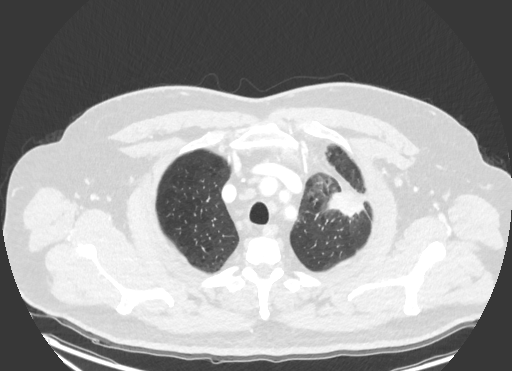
Chest CT, contrast-enhanced, series of four axial images, cranial to caudal, lung window settings.
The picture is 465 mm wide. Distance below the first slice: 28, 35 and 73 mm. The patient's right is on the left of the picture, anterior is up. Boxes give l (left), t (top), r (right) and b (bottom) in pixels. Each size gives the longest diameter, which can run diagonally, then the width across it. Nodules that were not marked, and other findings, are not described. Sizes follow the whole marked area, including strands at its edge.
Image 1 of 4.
A solid lesion is seen in the left upper lobe; it measures about 3.2 x 2.4 cm on this slice. Position: l=330, t=192, r=364, b=216.
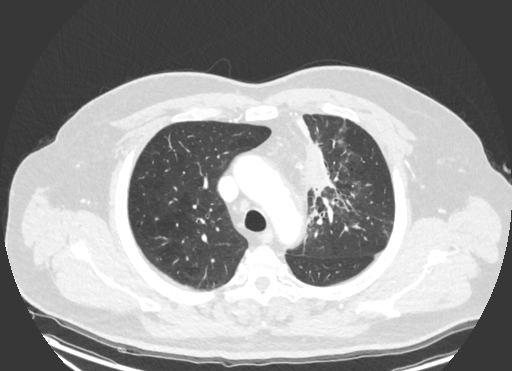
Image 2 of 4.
Solid lesion in the left upper lobe, about 5.3 x 2.1 cm. It lies within l=305, t=139, r=327, b=196.
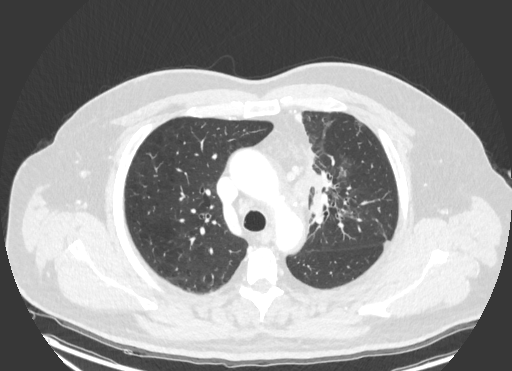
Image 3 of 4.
A solid lesion is seen in the left upper lobe; it measures about 6.0 x 2.5 cm on this slice. Location on the image: l=297, t=151, r=323, b=216.
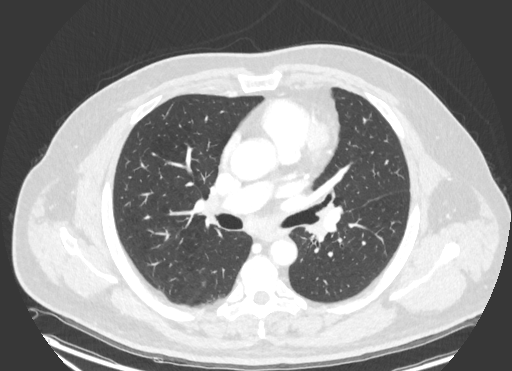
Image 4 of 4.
No nodule is recorded at this level.
Impression: Lesion in the left upper lobe, up to 6.0 cm on these images.